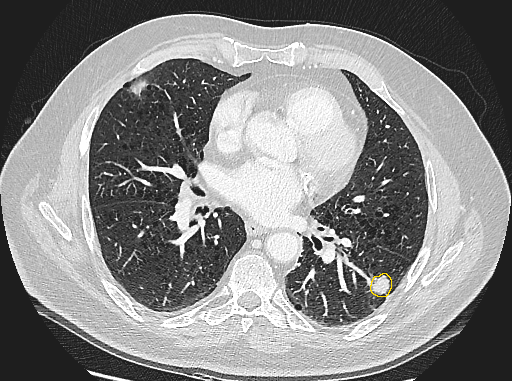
CT of the chest, contrast-enhanced, axial image at the level of the middle lung zones, lung window settings.
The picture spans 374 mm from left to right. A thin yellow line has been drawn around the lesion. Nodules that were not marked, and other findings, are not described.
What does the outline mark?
This slice shows a solid nodule of about 1.6 x 1.4 cm in the left mid lung, posterior.